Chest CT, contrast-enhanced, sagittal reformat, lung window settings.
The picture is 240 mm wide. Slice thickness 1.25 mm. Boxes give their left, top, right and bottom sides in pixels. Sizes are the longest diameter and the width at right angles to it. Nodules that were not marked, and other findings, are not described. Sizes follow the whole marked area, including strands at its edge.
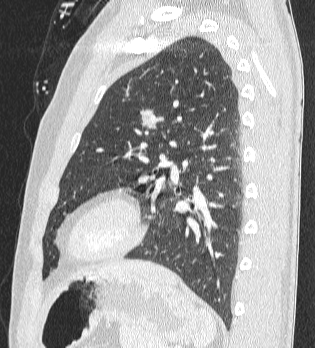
Description: Irregularly shaped solid nodule in the lung, about 1.8 x 1.4 cm. Position: left=142, top=110, right=163, bottom=127.